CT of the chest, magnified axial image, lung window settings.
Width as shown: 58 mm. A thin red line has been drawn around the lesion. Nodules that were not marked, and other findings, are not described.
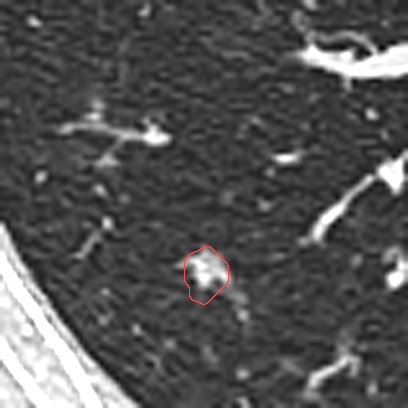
- Findings: Nodule in the lung, away from the chest wall, about 8 by 6 mm.